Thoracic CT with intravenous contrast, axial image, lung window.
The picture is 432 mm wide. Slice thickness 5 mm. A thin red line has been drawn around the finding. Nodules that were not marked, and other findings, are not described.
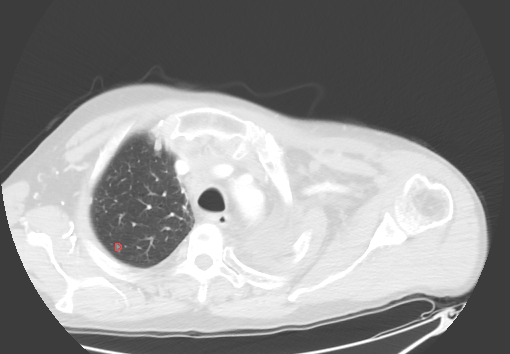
{"findings": "Nodule in the right lung, posteriorly, close to the pleura, about 0.5 x 0.4 cm.", "appearance": "Distance to the pleura is about 6 mm."}